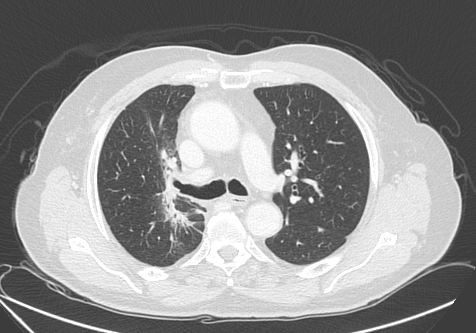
CT of the lungs with intravenous contrast, axial slice, lung window (level -600, width 1600 HU).
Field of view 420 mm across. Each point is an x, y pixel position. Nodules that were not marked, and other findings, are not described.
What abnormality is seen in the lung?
A solid nodule is seen in the left lung, posterior; it measures about 5 mm on this slice. It is larger on the slices below.
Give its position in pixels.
It lies at (320, 229).